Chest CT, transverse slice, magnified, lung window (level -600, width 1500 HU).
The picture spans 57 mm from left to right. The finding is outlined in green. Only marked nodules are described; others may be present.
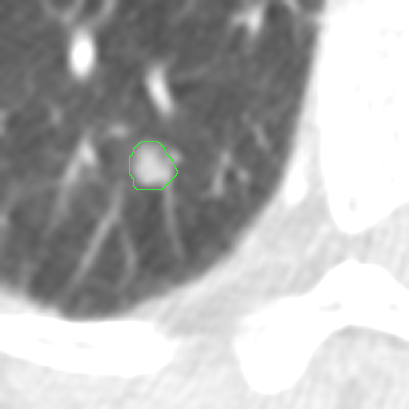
This slice shows a solid nodule of about 0.7 x 0.6 cm in the lung.